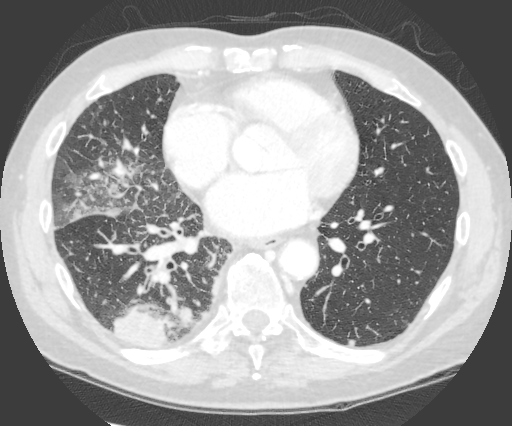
Thoracic CT, contrast-enhanced, transverse slice, lung window settings.
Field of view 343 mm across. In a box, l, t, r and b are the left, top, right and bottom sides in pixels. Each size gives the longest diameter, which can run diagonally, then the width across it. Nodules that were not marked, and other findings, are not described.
On this image: A solid pulmonary nodule is seen in the right lower lung, posterior; it measures about 13 by 8 mm on this slice. It lies within l=181, t=306, r=191, b=323.